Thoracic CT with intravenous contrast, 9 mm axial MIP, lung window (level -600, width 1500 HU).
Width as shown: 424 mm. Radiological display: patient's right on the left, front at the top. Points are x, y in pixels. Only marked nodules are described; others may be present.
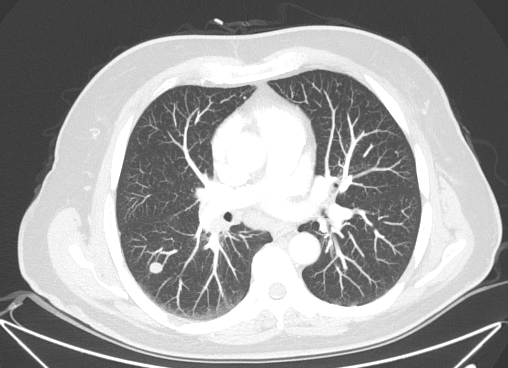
FINDINGS: Solid nodule in the right mid zone, posteriorly, about 12 x 9 mm. Location on the image: (155, 268).
Summary: 12 mm solid nodule in the mid zone of the right lung.